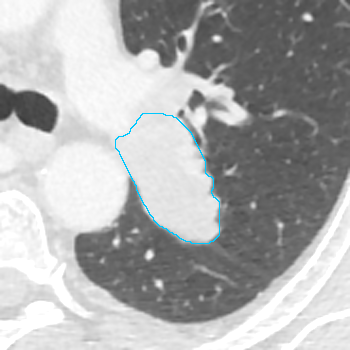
Chest CT, axial slice, magnified, lung window settings.
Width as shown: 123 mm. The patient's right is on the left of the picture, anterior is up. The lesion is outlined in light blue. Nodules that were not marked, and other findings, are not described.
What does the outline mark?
This slice shows a solid mass of about 50 by 26 mm in the lung.